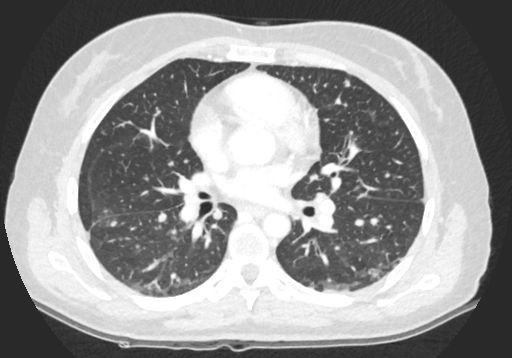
CT of the lungs, contrast-enhanced, axial image, lung window settings.
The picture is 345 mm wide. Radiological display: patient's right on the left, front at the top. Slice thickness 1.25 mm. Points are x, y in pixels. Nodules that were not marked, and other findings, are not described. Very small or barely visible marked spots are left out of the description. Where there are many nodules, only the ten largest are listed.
This slice shows at least 12 nodules. (1) Pulmonary nodule, 6 by 4 mm, in the right mid lung, away from the chest wall, at (114, 223). (2) 5 by 3 mm pulmonary nodule in the right mid zone, away from the chest wall, at (146, 179). (3) 5 mm pulmonary nodule in the right mid zone, away from the chest wall, at (171, 164). (4) 4 mm pulmonary nodule in the mid zone of the right lung, posteriorly, at (174, 232). (5) Pulmonary nodule, 4 mm, in the right mid zone, at (186, 161). (6) Pulmonary nodule, 6 mm, in the left mid zone, at (315, 177). (7) Pulmonary nodule, 4 mm, in the mid zone of the left lung, posterior, away from the chest wall, at (337, 248). (8) Pulmonary nodule, 6 by 4 mm, in the left mid zone, anterior, at (347, 82). (9) Pulmonary nodule, 9 by 6 mm, in the left mid lung, away from the chest wall, at (359, 222). (10) Pulmonary nodule, 6 mm, in the left mid zone, surrounded by aerated lung, at (374, 222).